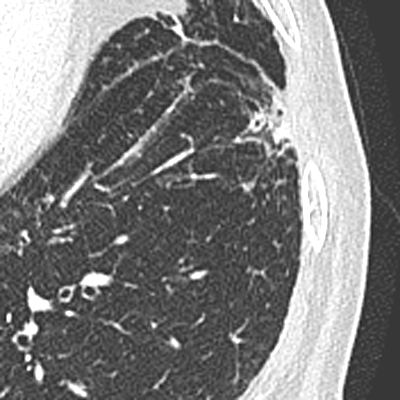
CT of the chest, series of seven magnified axial images, cranial to caudal, lung window settings.
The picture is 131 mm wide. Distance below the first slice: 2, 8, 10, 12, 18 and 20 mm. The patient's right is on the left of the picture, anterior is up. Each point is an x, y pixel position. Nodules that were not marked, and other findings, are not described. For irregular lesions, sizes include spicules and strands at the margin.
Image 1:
Solid nodule in the lung, about 1.8 x 1.0 cm.
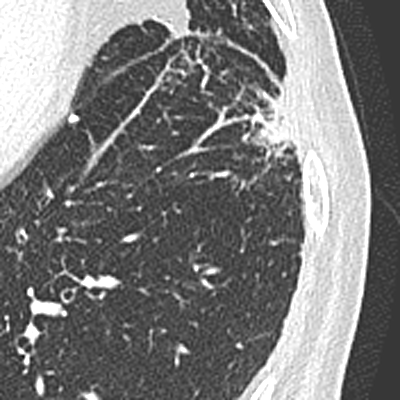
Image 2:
Solid nodule in the lung, about 2.6 x 1.5 cm.
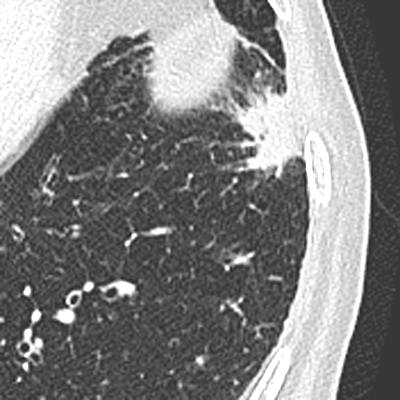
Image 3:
Solid nodule in the lung, about 2.6 x 2.3 cm.
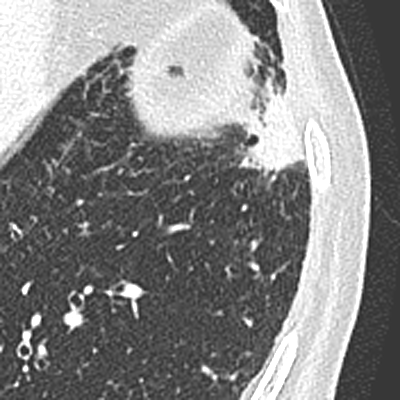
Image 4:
Solid nodule in the lung, about 2.7 x 2.2 cm. It is of uniform soft-tissue density and hides the vessels within it.
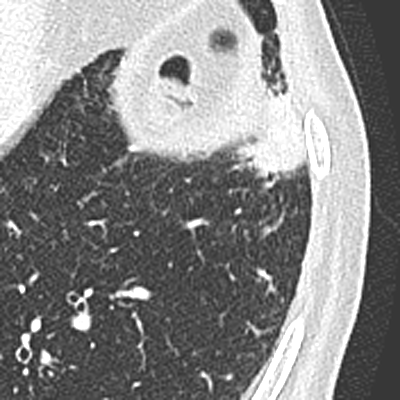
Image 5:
There is a solid nodule in the lung, measuring about 2.9 x 2.2 cm.
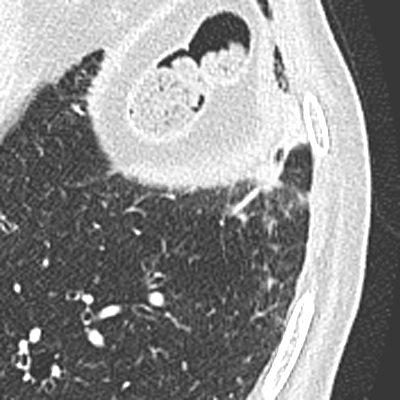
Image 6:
There is a solid mass in the lung, measuring about 3.3 x 1.3 cm.
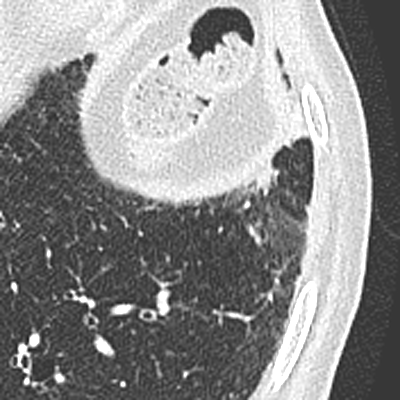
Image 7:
There are two pulmonary nodules on this slice. (1) 1.0 x 0.5 cm solid nodule, at (265, 178). (2) 1.5 x 0.7 cm solid nodule, at (298, 132).
Conclusion: These slices show multiple lesions.